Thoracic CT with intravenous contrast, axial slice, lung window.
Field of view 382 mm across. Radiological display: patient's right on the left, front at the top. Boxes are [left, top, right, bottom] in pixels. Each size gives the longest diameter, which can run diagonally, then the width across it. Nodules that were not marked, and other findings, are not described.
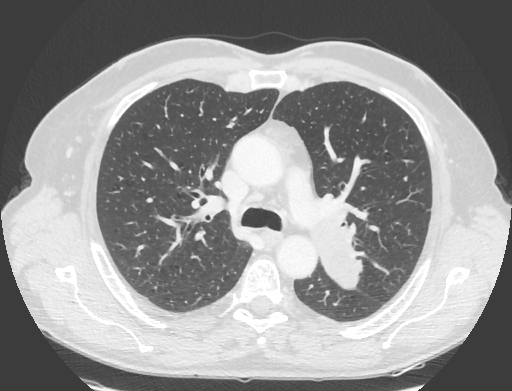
A solid lung mass is seen in the left upper zone, posteriorly, against the mediastinum or hilum; it measures about 6.2 x 3.2 cm on this slice. Its bounding box is [311, 209, 361, 289].